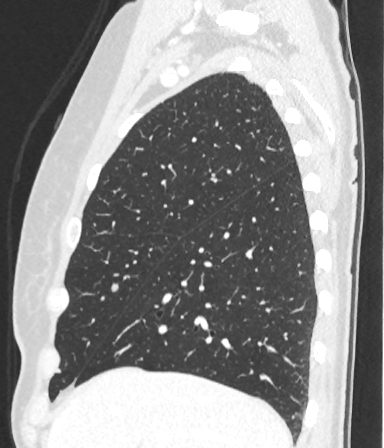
Thoracic CT, contrast-enhanced, sagittal reconstruction, lung window settings.
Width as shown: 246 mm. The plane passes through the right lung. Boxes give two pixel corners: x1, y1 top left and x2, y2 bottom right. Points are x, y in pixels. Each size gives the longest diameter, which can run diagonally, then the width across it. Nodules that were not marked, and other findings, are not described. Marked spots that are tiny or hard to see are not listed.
Description: This plane shows at least two nodules. (1) 3 mm nodule in the right lower zone, anterior, at (58, 371). (2) 6 mm solid nodule in the right lung, anteriorly, within x1=112 y1=283 x2=118 y2=291.
Conclusion: Multiple pulmonary nodules, up to 6 mm here.